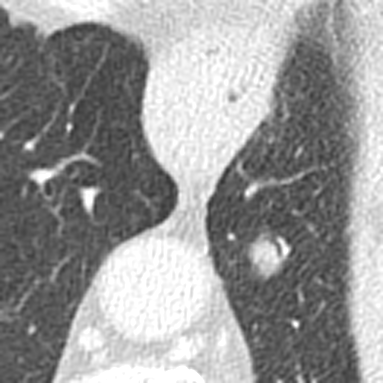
CT of the chest, eight magnified axial slices from top to bottom, lung window settings.
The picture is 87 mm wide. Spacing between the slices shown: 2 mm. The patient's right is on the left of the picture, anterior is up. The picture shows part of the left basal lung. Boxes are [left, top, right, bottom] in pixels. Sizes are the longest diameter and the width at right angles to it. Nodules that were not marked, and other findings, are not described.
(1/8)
This slice shows a solid lung nodule of about 9 x 7 mm in the left basal lung. It is larger on the slices below. Its bounding box is [254, 240, 283, 277].
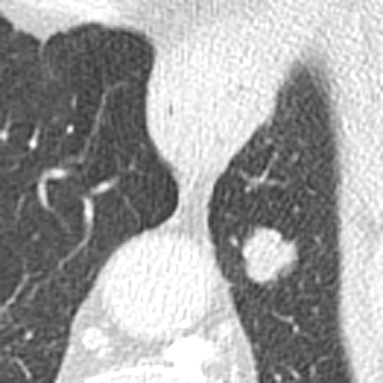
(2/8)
There is a solid lung nodule in the left basal zone, measuring about 14 x 12 mm. It lies within [243, 231, 297, 286].
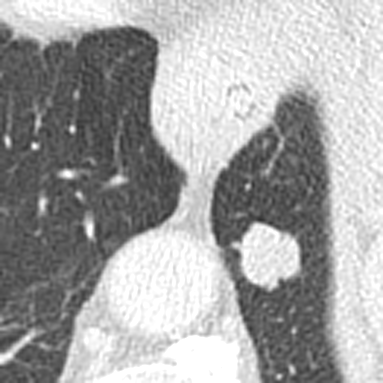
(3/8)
There is a solid lung nodule in the left basal zone, measuring about 17 x 14 mm. It is dense throughout, with no ground-glass part. It lies within [243, 222, 303, 288].
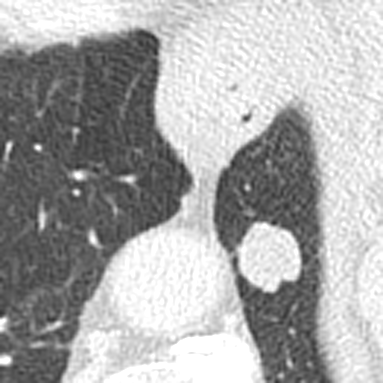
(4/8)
This slice shows a solid lung nodule of about 17 x 15 mm in the basal zone of the left lung. Its bounding box is [240, 222, 303, 294].
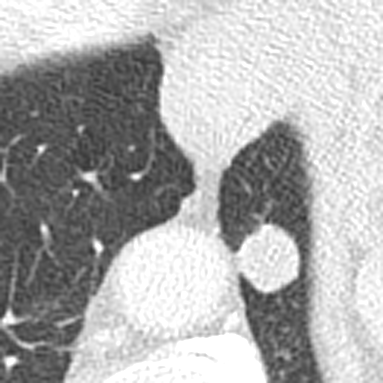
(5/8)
Round solid lung nodule in the left basal zone, about 16 x 14 mm. Its bounding box is [240, 225, 300, 294].
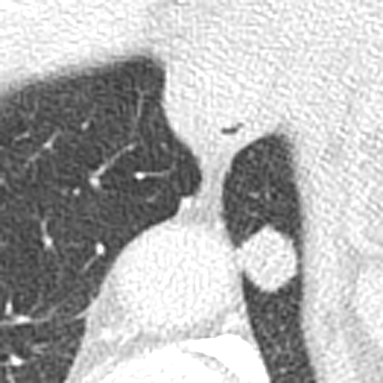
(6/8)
A solid lung nodule is seen in the left basal lung; it measures about 17 x 14 mm on this slice. It lies within [240, 222, 300, 294].
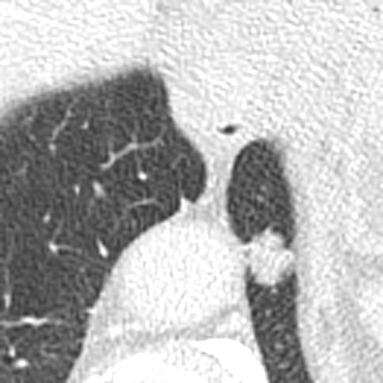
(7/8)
There is a solid lung nodule in the left basal zone, measuring about 15 x 12 mm. Position: [246, 228, 297, 291].
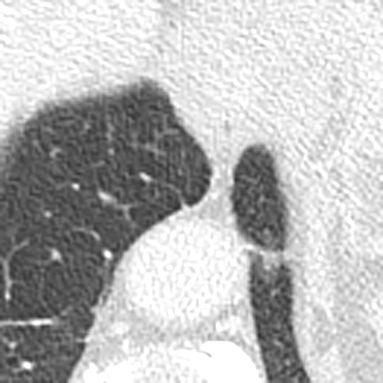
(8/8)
A solid lung nodule is seen in the basal zone of the left lung; it measures about 7 mm on this slice. It is larger on the slices above. Its bounding box is [260, 251, 283, 282].
Summary: Solid lung nodule in the left basal lung. It measures 17 x 15 mm on its widest slice and 16 mm from top to bottom, volume about 2 mL.